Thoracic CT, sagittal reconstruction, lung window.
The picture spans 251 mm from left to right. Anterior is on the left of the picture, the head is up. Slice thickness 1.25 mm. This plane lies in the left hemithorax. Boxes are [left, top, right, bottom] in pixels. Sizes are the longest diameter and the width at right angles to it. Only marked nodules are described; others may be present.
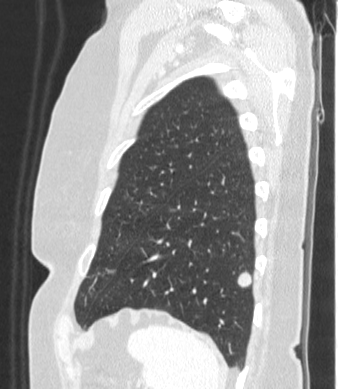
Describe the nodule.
A solid pulmonary nodule is seen in the left lower lobe, posteriorly; it measures about 12 x 11 mm on this plane.
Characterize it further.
It is dense throughout, with no ground-glass part.
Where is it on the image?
Position: [238, 273, 251, 285].